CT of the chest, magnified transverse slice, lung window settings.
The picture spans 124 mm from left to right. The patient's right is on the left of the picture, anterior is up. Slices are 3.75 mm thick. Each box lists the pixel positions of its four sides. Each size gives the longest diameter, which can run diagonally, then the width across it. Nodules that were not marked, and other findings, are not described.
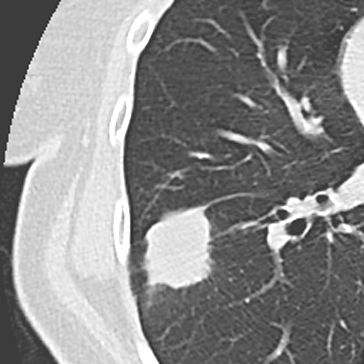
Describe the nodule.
Solid mass in the lung, peripheral, about 32 x 26 mm.
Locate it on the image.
Position: left=146, top=207, right=211, bottom=289.